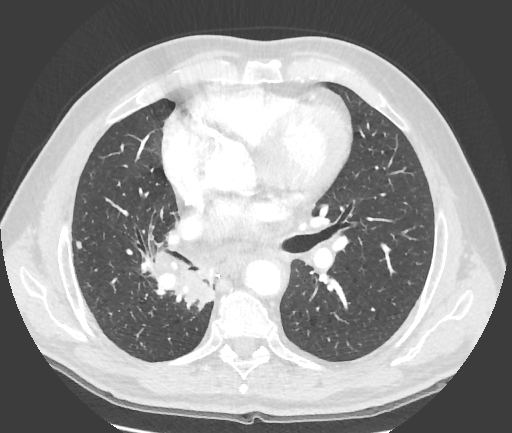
CT of the lungs, axial image at the level of the middle lung zones, lung window.
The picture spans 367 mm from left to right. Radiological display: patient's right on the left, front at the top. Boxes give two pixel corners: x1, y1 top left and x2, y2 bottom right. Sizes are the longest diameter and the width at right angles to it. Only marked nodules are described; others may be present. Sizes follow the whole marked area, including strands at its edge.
FINDINGS: Lobulated or irregular solid mass in the mid zone of the right lung, posteriorly, against the mediastinum or hilum, about 33 x 21 mm. It is dense throughout, with no ground-glass part. Location on the image: x1=177 y1=266 x2=215 y2=305.